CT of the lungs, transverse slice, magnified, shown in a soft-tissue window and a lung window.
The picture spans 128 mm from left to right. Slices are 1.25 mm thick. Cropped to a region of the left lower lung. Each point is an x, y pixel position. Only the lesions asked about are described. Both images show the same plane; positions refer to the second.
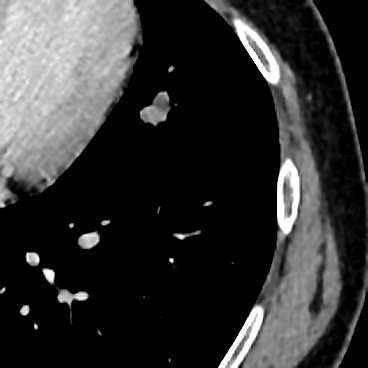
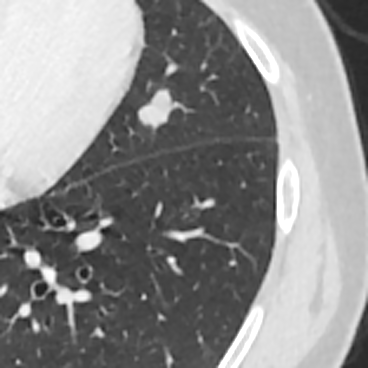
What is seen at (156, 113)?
Solid pulmonary nodule in the left lower zone, about 13 x 9 mm.